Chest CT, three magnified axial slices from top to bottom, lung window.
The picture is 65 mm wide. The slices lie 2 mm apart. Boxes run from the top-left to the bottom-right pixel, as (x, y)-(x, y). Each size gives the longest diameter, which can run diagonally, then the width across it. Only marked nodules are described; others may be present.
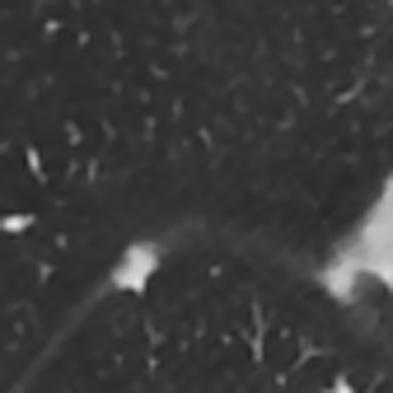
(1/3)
This slice shows two pulmonary nodules. (1) 0.9 x 0.6 cm solid nodule, surrounded by aerated lung, within (114, 243)-(158, 292). (2) 0.7 x 0.5 cm nodule, within (328, 264)-(359, 308).
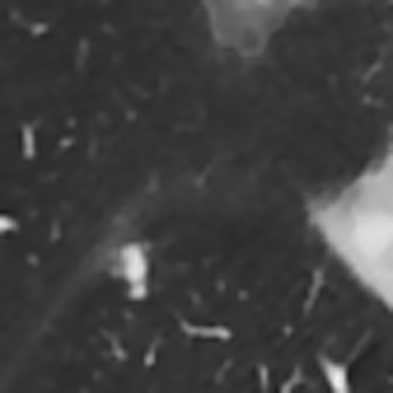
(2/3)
A solid nodule is seen in the lung, away from the chest wall; it measures about 0.9 x 0.7 cm on this slice. Position: (112, 243)-(149, 298).
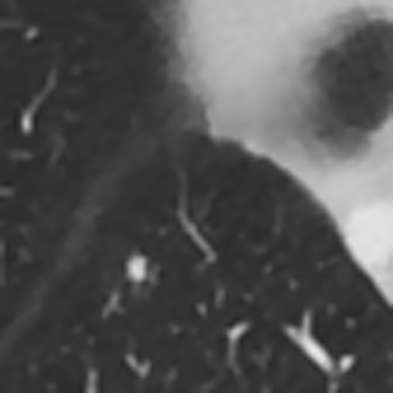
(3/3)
This slice shows a solid nodule of about 0.5 x 0.4 cm in the lung. This slice passes near its lower edge. Location on the image: (126, 257)-(149, 284).
Impression: These slices show multiple nodules.